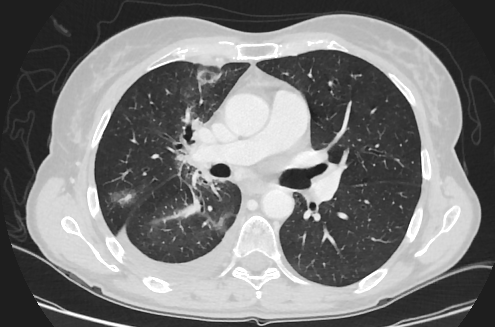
CT of the chest, series of four axial images, cranial to caudal, lung window settings.
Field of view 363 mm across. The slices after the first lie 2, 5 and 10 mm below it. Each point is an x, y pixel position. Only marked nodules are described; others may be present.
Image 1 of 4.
This slice shows a part-solid nodule of about 17 x 10 mm in the right mid zone. It lies at (122, 199).
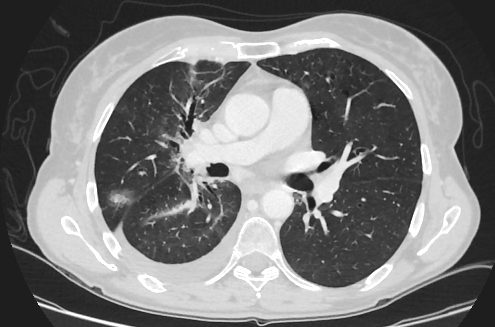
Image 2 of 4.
There is an oval part-solid nodule in the mid zone of the right lung, peripheral, measuring about 18 x 13 mm. Position: (121, 198).
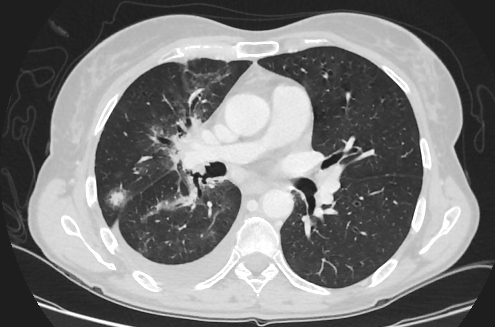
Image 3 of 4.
There is a part-solid nodule in the right mid zone, peripheral, measuring about 18 x 15 mm. A solid component lies within ground-glass opacity. Its solid component is about 11 mm across. Location on the image: (116, 200).
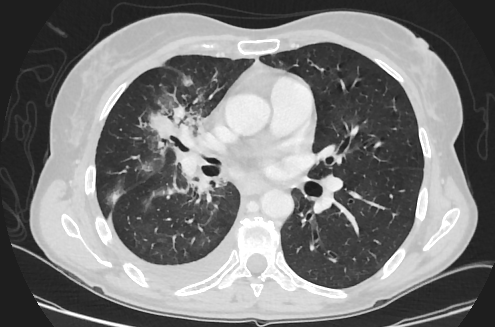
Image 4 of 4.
This slice shows two pulmonary nodules. (1) Part-solid nodule, 16 x 8 mm, in the right mid lung, at (118, 192). (2) 10 x 7 mm part-solid nodule in the mid zone of the right lung, anterior, at (187, 81).
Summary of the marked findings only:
Multiple pulmonary nodules in the right lung.